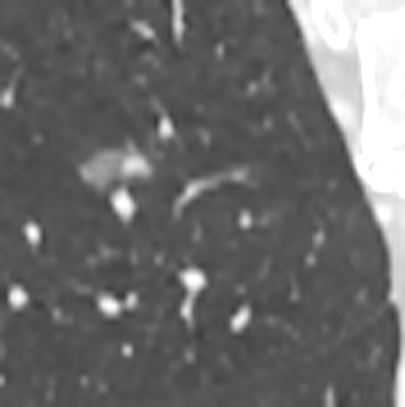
Chest CT, coronal reformatted image, magnified, lung window settings.
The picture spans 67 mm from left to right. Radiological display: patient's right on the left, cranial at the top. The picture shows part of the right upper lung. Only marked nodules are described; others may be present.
On this image: There is a part-solid pulmonary nodule in the right upper zone, measuring about 1.2 x 0.7 cm.